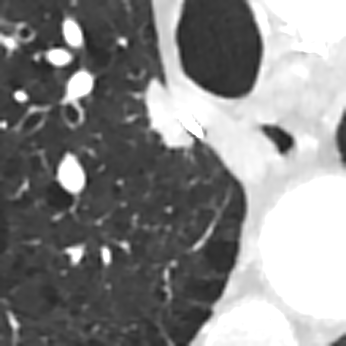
Chest CT, enlarged transverse slice, lung window (level -550, width 1400 HU).
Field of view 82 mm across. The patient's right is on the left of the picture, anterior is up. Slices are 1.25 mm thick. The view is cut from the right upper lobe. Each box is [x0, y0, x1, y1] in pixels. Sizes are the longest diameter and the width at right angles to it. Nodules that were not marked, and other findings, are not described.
Findings: There is a solid nodule in the right upper lobe, abutting the mediastinal or hilar structures, measuring about 1.8 x 0.8 cm. It is of uniform soft-tissue density and hides the vessels within it. Its bounding box is [149, 81, 195, 148].